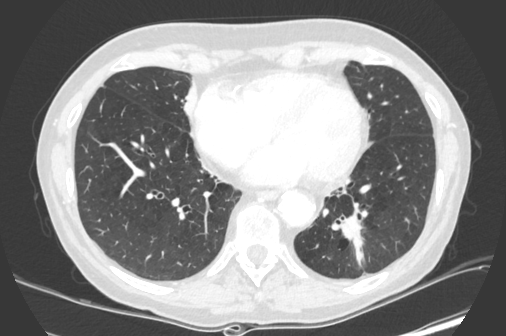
Thoracic CT with intravenous contrast, series of four axial images, cranial to caudal, lung window settings.
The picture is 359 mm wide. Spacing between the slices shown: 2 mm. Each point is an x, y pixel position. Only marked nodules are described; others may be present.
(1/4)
Solid nodule in the left lower lobe, posterior, surrounded by aerated lung, about 26 x 15 mm. Position: (351, 227).
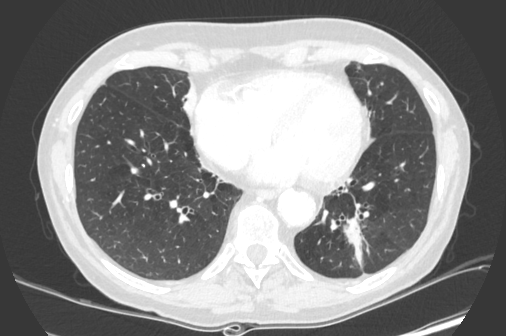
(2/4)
At this level it is about 21 x 13 mm. It lies at (353, 232).
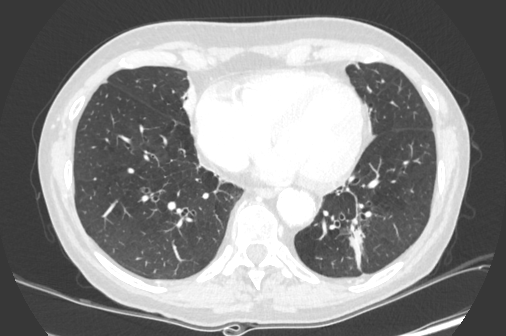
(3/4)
The nodule measures about 14 x 10 mm here. Location on the image: (355, 242).
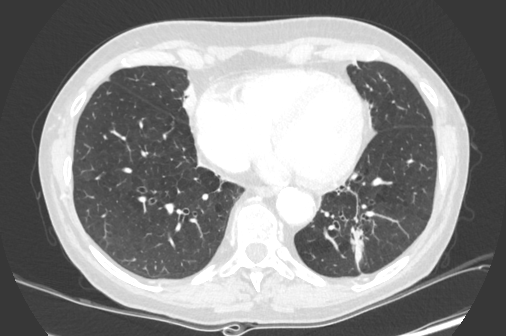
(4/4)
At this level it is about 7 mm. Position: (357, 234).
Summary: Solid nodule in the left lower lobe, up to 26 mm on these images.